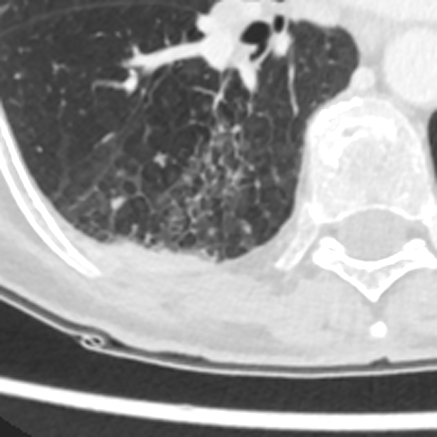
Chest CT, transverse slice, magnified, lung window.
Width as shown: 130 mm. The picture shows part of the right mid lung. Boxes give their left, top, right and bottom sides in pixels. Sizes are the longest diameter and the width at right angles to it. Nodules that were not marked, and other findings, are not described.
FINDINGS: This slice shows two pulmonary lesions. (1) 0.6 x 0.4 cm solid nodule in the right lung, within left=108, top=196, right=125, bottom=213. (2) Elongated, band-like lesion, 4.1 x 0.9 cm, in the right mid zone, within left=77, top=230, right=212, bottom=269.
Impression: Two pulmonary lesions, the largest 4.1 cm on this slice.